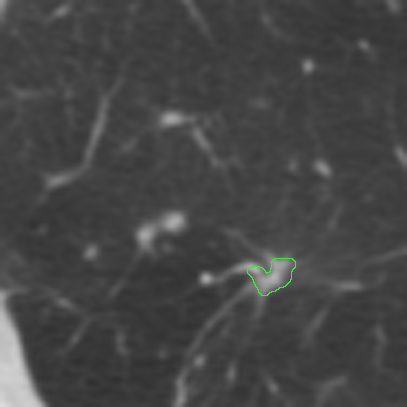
Chest CT, targeted axial image, lung window (level -500, width 1500 HU).
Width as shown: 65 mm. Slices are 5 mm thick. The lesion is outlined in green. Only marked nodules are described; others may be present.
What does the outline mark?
There is a pulmonary nodule, measuring about 0.7 x 0.5 cm.